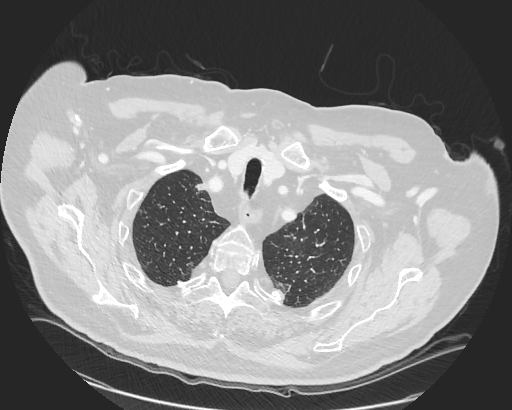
CT of the lungs with intravenous contrast, an overview slice, then enlarged views.
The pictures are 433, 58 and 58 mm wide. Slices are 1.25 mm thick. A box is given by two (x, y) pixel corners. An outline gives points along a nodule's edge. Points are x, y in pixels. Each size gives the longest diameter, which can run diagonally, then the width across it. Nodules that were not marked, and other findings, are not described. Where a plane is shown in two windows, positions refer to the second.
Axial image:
There is a solid nodule in the right upper lobe, anterior, against the mediastinum or hilum, measuring about 0.7 x 0.6 cm. Its bounding box is (197, 183)-(205, 190).
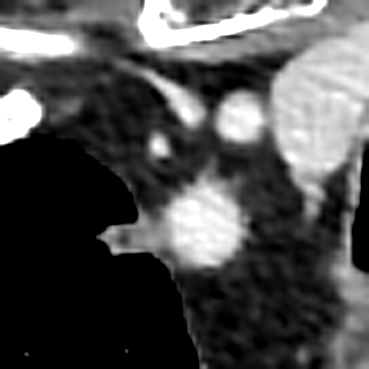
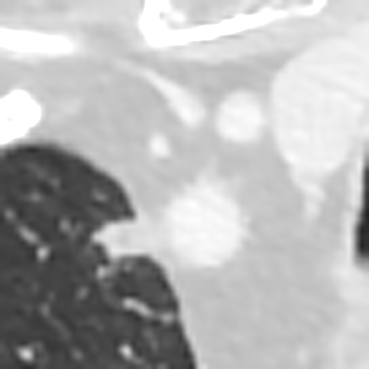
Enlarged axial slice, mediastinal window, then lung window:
There is a solid nodule in the lung, abutting the mediastinal or hilar structures, measuring about 0.7 x 0.6 cm. Outline: (138, 219) (105, 240) (122, 259) (138, 259) (150, 247).
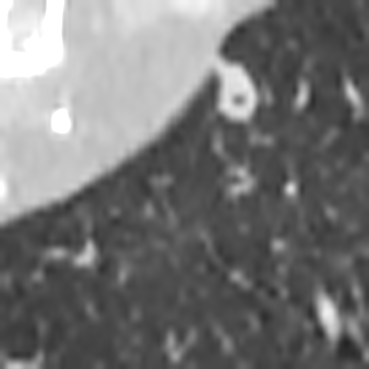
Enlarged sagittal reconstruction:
There is a solid nodule in the lung, measuring about 0.8 x 0.5 cm. It lies within (223, 72)-(256, 119).
Impression: Solid nodule in the right upper lobe. It has a volume of about 160 mm³ and a craniocaudal extent of 8 mm.